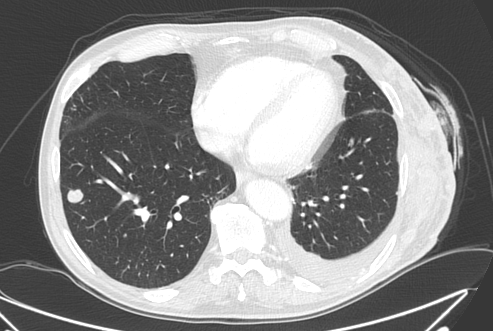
Thoracic CT with intravenous contrast, whole-chest slice followed by magnified views.
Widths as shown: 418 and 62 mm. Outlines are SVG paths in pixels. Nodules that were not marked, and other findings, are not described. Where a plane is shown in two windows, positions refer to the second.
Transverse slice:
A solid nodule is seen in the right lung, close to the pleura; it measures about 1.6 x 1.3 cm on this slice. Outline: M80 188L76 190H70L67 195V199L70 202L77 203L83 198L84 194L81 191Z.
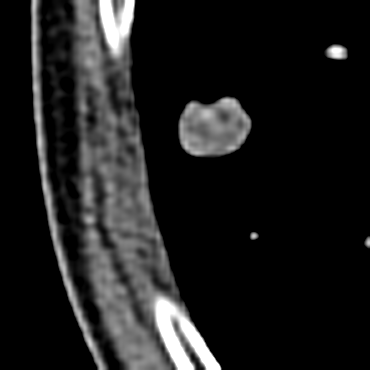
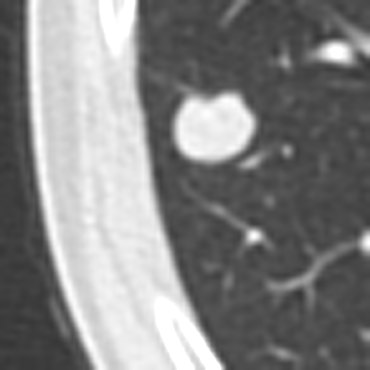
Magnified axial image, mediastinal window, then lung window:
Solid nodule in the lung, subpleural, about 1.6 x 1.3 cm. On the soft-tissue window it remains visible, about 30 HU. Its outline runs through M243 89L192 96L183 103L172 141L187 159L200 166H225L257 139L262 119Z.
Summary: Solid nodule in the right lung, up to 1.6 cm on these images.